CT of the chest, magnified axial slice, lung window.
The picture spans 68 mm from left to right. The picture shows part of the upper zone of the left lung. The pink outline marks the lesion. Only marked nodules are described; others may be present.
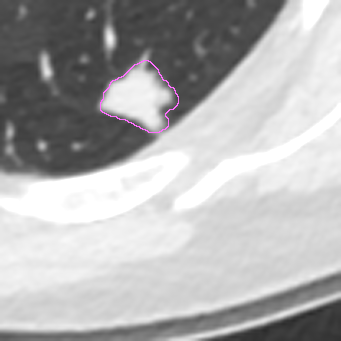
- Findings: This slice shows a solid nodule of about 15 x 14 mm in the upper zone of the left lung, against the costal pleura.
- Appearance: It is of uniform soft-tissue density and hides the vessels within it.